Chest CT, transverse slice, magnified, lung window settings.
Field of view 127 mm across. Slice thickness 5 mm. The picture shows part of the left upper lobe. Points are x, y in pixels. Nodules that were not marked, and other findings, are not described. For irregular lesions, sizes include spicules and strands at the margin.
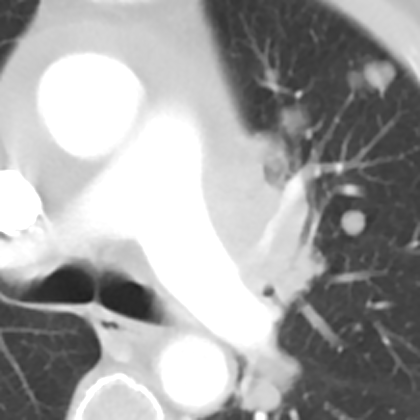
At least five lesions are seen on this slice. (1) Solid pulmonary nodule, 12 x 11 mm, in the left lung, at (261, 394). (2) Pulmonary nodule, 4 mm, in the left lung, at (272, 73). (3) 60 x 30 mm irregular mass or group of merging nodules in the left upper lobe, at (271, 220). (4) 7 mm pulmonary nodule in the left lung, surrounded by aerated lung, at (354, 223). (5) Solid pulmonary nodule, 15 x 10 mm, in the left lung, at (380, 74).